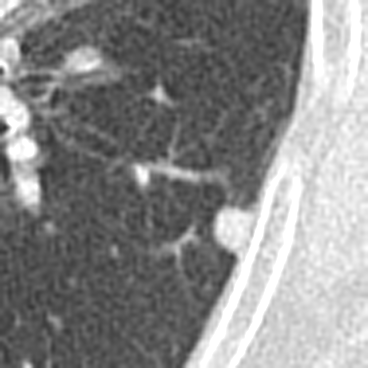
CT of the lungs, axial image, magnified, lung window (level -600, width 1600 HU).
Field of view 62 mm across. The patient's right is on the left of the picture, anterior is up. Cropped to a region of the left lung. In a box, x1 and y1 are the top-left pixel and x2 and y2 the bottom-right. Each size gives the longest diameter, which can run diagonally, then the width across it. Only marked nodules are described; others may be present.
On this image: An oval solid nodule is seen in the left lung, abutting the pleura; it measures about 9 x 6 mm on this slice. Position: x1=215 y1=208 x2=253 y2=253.
IMPRESSION: Left lung: solid nodule, 8 mm in average diameter.